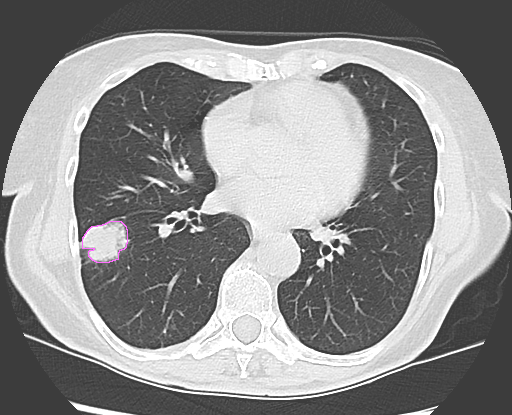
CT of the chest, axial image, lung window (level -600, width 1600 HU).
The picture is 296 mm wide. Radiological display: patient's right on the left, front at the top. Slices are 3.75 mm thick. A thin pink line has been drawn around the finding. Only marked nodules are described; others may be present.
{"findings": "There is a solid mass in the right lower lung, close to the pleura, measuring about 27 x 23 mm."}